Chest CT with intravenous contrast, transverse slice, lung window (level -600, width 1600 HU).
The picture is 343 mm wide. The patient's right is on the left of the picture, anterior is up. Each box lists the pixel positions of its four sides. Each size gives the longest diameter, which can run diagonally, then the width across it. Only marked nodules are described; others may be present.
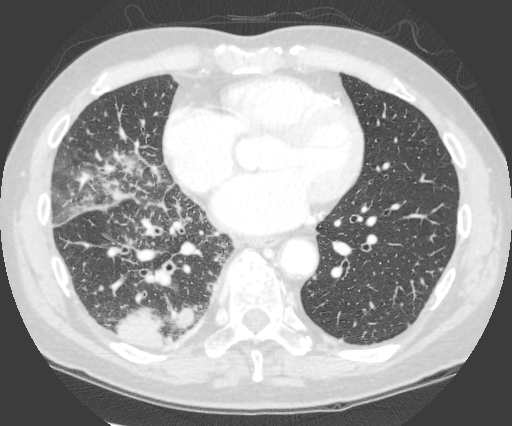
A solid lung nodule is seen in the right lower lobe, posteriorly; it measures about 1.4 x 1.0 cm on this slice. It is dense throughout, with no ground-glass part. Location on the image: left=177, top=309, right=193, bottom=327.